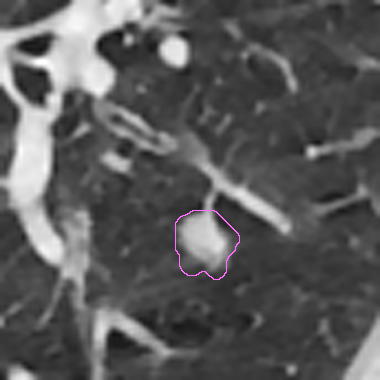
CT of the lungs, magnified axial slice, lung window.
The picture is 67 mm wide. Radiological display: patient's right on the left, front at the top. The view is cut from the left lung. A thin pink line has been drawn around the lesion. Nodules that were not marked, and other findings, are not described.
On this image: A solid nodule is seen in the left lung, surrounded by aerated lung; it measures about 12 by 11 mm on this slice.